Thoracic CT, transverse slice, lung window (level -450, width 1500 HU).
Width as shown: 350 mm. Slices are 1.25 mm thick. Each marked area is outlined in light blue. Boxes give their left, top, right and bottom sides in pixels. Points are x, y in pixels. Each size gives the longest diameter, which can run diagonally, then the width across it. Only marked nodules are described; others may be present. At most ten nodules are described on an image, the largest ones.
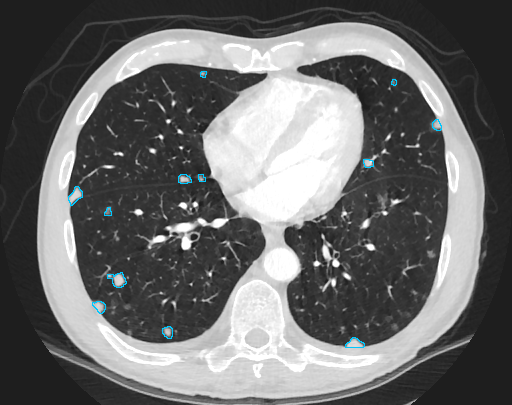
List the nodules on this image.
At least 12 nodules are seen on this slice. (1) 13 x 8 mm nodule in the lower zone of the right lung, abutting the pleura, within left=69, top=187, right=81, bottom=204. (2) 9 x 6 mm nodule in the right lower zone, posterior, within left=93, top=302, right=104, bottom=312. (3) 5 x 3 mm nodule in the right lower lung, at (108, 212). (4) 13 x 10 mm irregular nodule or cluster of touching nodules in the right lower lung, posteriorly, surrounded by aerated lung, within left=108, top=273, right=125, bottom=286. (5) 7 mm nodule in the right lower zone, posterior, close to the pleura, within left=163, top=327, right=171, bottom=337. (6) 8 x 6 mm nodule in the lower zone of the right lung, away from the chest wall, within left=179, top=175, right=190, bottom=182. (7) Nodule, 5 mm, in the right lower lung, at (201, 178). (8) 12 x 6 mm nodule in the left lower zone, posterior, in contact with the chest wall pleura, within left=346, top=338, right=363, bottom=346. (9) Nodule, 6 mm, in the left lower lung, within left=364, top=160, right=372, bottom=166. (10) Nodule, 7 x 5 mm, in the lower zone of the left lung, anteriorly, abutting the pleura, within left=433, top=120, right=440, bottom=129.